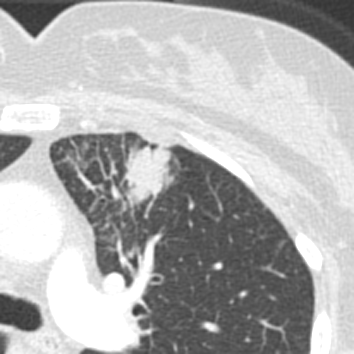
Chest CT, enlarged axial slice, lung window (level -600, width 1500 HU).
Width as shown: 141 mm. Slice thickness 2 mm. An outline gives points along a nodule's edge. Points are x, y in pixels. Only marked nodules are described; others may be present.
This slice shows a solid nodule of about 23 by 17 mm in the lung. Its edge follows 168,150 144,150 133,159 129,176 131,190 135,196 148,198 162,190 169,165.